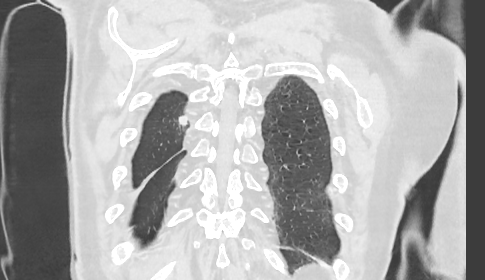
CT of the lungs, contrast-enhanced, coronal reformatted image, lung window settings.
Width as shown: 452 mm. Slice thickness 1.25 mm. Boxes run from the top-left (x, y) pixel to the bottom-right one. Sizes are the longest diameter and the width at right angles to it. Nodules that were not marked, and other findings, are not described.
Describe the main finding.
Solid nodule in the right mid zone, about 1.1 x 1.0 cm.
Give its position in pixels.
It lies within (178, 115) to (188, 126).